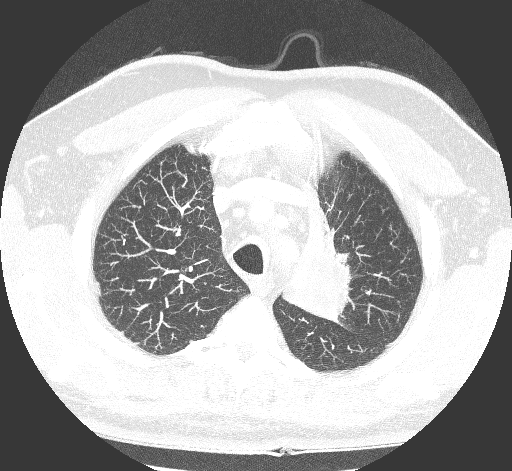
CT of the chest, contrast-enhanced, 9 mm axial MIP, lung window settings.
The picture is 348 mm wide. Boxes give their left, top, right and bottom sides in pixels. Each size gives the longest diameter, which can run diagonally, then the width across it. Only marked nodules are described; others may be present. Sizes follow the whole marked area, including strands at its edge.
Findings: Lobulated or irregular solid mass in the left upper lobe, about 10.6 x 5.0 cm. Its bounding box is left=282, top=175, right=351, bottom=324.
Conclusion: 10.6 cm solid mass in the left upper lobe.